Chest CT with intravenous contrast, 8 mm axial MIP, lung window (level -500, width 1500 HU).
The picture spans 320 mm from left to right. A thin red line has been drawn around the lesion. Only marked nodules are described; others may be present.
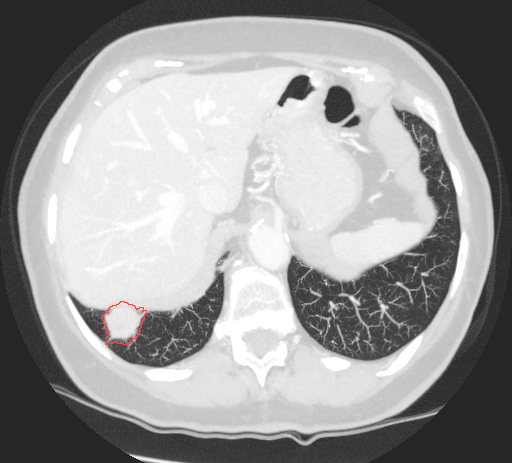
Description: This projection shows a solid pulmonary nodule of about 3.2 x 2.4 cm in the right lower lobe.
Conclusion: Solid pulmonary nodule in the right lower lobe, 3.2 cm.